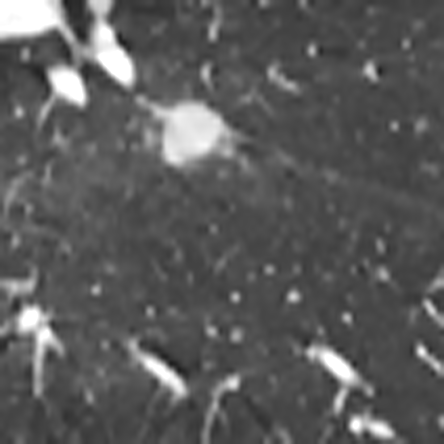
CT of the chest, magnified coronal reformatted image, lung window.
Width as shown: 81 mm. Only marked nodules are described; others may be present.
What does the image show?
There is a solid nodule in the lung, measuring about 14 by 12 mm.